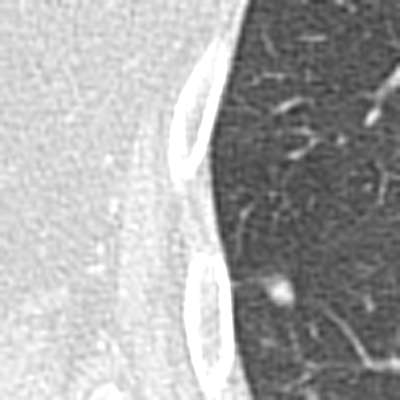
Thoracic CT, transverse slice, magnified, lung window settings.
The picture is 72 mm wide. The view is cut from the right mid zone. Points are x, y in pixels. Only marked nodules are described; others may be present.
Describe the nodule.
A nodule is seen in the mid zone of the right lung, subpleural; it measures about 6 mm on this slice.
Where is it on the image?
It lies at (282, 294).